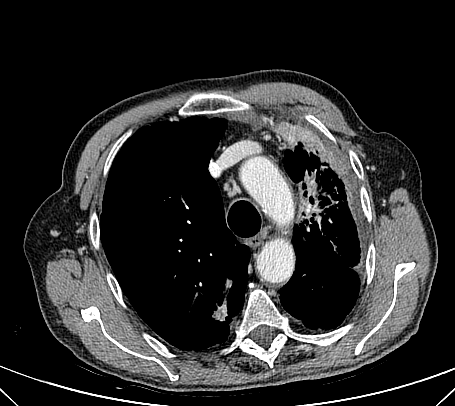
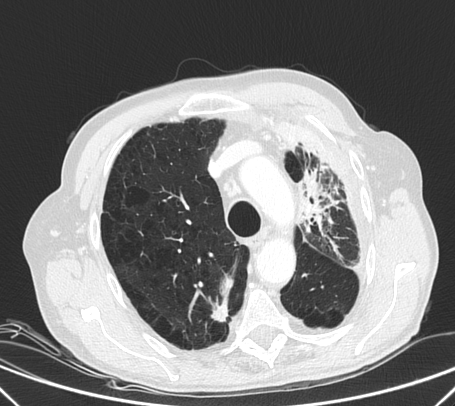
Chest CT with intravenous contrast, axial image, mediastinal window, then lung window.
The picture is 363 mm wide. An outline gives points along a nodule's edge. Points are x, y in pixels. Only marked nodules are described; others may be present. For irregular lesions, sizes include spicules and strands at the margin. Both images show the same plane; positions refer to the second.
On this image: There is a group of merging nodules or irregular mass in the lung, posteriorly, measuring about 4.1 x 1.8 cm. Outline: 225,273 220,285 223,295 222,302 220,304 218,299 214,302 210,298 213,308 210,317 218,323 226,322 228,299 234,283 233,279.